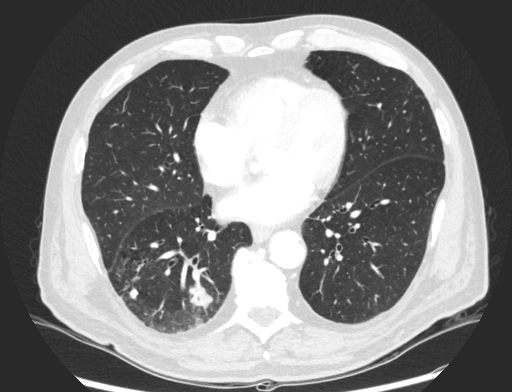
Thoracic CT with intravenous contrast, transverse slice, lung window (level -550, width 1400 HU).
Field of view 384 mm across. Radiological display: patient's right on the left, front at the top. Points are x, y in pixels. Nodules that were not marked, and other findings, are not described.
There are two pulmonary nodules on this slice. (1) Nodule, 8 mm, in the right lower lobe, posterior, at (134, 294). (2) Solid nodule, 23 by 17 mm, in the right mid lung, posterior, at (200, 297).